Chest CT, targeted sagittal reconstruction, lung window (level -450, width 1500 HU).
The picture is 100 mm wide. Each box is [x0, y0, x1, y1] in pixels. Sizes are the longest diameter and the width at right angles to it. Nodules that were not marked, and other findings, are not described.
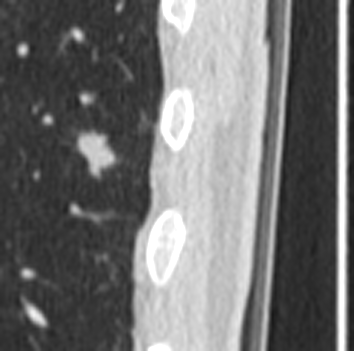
This plane shows a solid nodule of about 13 by 9 mm in the lung. It is of uniform soft-tissue density and hides the vessels within it. Position: [78, 131, 117, 169].